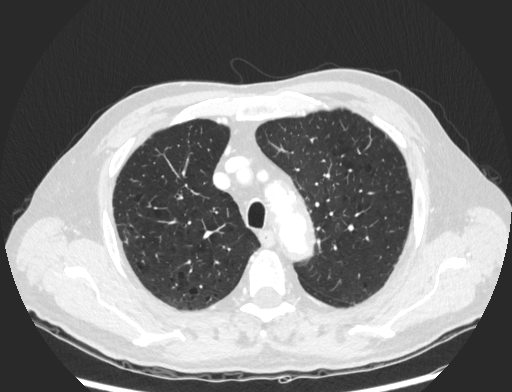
Chest CT, contrast-enhanced, six axial slices from top to bottom, lung window.
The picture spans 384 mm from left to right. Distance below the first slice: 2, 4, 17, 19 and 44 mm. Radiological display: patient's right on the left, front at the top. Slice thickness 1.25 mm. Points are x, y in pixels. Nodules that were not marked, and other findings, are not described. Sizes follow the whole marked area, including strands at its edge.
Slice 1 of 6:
There is a pulmonary nodule in the right upper zone, measuring about 7 x 4 mm. Location on the image: (126, 242).
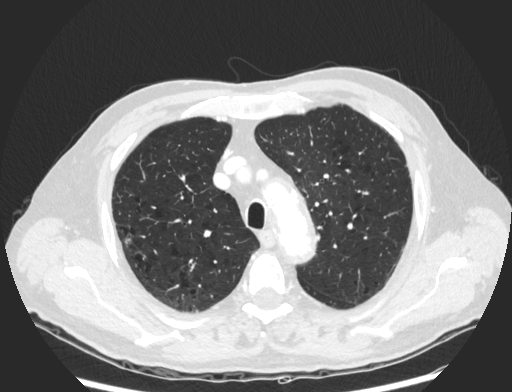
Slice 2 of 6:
There is a pulmonary nodule in the right upper lung, peripheral, measuring about 7 mm. It lies at (128, 241).
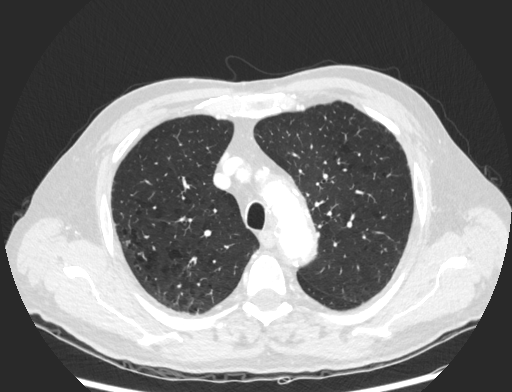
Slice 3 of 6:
There is a pulmonary nodule in the right upper lung, measuring about 5 mm. Location on the image: (128, 242).
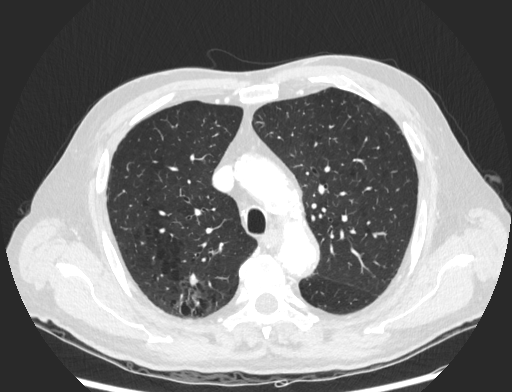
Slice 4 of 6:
This slice shows a solid pulmonary nodule of about 10 x 7 mm in the right upper zone, posteriorly, surrounded by aerated lung. It is dense throughout, with no ground-glass part. Position: (193, 280).
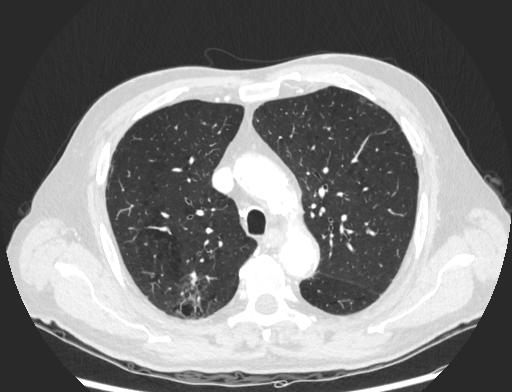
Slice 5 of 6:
This slice shows a solid pulmonary nodule of about 8 x 5 mm in the right upper lung, posteriorly. It lies at (195, 280).
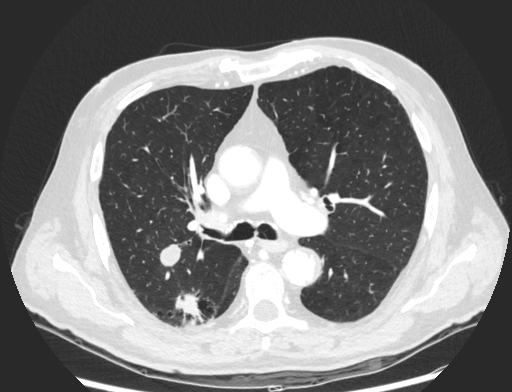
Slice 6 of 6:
At least two nodules are seen on this slice. (1) 19 x 15 mm solid pulmonary nodule in the right lung, away from the chest wall, at (170, 256). (2) Cluster of touching nodules or irregular nodule, 29 x 22 mm, in the right mid lung, posterior, at (187, 303).
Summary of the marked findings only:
Multiple pulmonary nodules in the right lung.